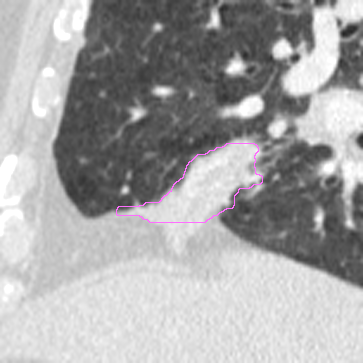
CT of the lungs, magnified sagittal reformat, lung window settings.
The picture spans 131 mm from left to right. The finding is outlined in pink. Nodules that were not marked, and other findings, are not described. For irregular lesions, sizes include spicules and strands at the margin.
An irregular solid mass is seen in the lung; it measures about 55 x 22 mm on this plane. It is dense throughout, with no ground-glass part.